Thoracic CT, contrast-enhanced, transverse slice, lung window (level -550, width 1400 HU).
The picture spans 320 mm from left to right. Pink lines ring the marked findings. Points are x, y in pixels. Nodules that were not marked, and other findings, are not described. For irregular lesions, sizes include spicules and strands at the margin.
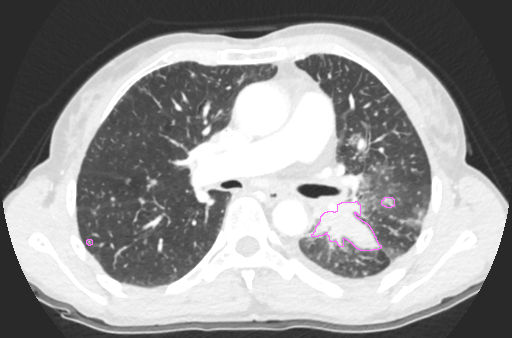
On this image: This slice shows at least three lesions. (1) Nodule, 3 mm, in the right mid lung, posteriorly, peripheral, at (89, 242). (2) 43 x 29 mm group of merging nodules or irregular mass in the left lung, posterior, at (343, 224). (3) 8 x 6 mm nodule in the left mid lung, surrounded by aerated lung, at (388, 202).
Conclusion: Multiple pulmonary lesions in both lungs, up to 43 mm here.